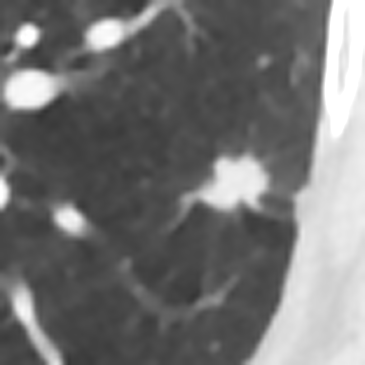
CT of the lungs, enlarged axial image, lung window (level -600, width 1500 HU).
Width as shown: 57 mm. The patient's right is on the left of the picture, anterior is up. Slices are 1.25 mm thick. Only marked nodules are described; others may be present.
Description: This slice shows a solid nodule of about 12 x 9 mm in the lung, close to the pleura. It is of uniform soft-tissue density and hides the vessels within it.
Conclusion: Solid nodule in the lung, 12 mm.